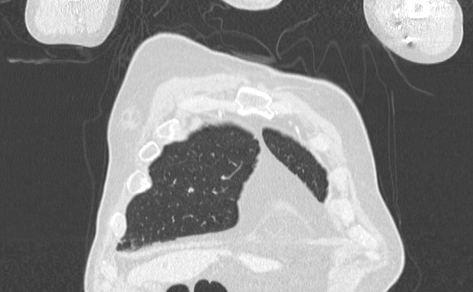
CT of the chest with intravenous contrast, coronal reconstruction, lung window settings.
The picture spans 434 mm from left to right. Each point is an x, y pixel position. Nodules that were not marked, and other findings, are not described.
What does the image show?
There is a pulmonary nodule in the lower zone of the right lung, measuring about 0.6 x 0.4 cm.
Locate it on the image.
It lies at (191, 189).